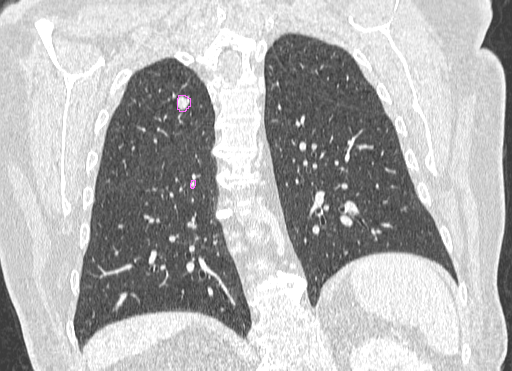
Chest CT, coronal reformat, lung window settings.
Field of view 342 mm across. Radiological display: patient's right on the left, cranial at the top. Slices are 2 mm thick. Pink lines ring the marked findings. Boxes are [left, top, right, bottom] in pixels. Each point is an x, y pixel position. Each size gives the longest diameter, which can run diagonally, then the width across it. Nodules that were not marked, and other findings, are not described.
FINDINGS: This plane shows two pulmonary nodules. (1) Solid nodule, 1.0 x 0.9 cm, in the right upper zone, within [178, 96, 189, 110]. (2) Nodule, 0.5 x 0.2 cm, in the right mid lung, at (193, 182).
Summary: Multiple pulmonary nodules in the right lung, up to 1.0 cm here.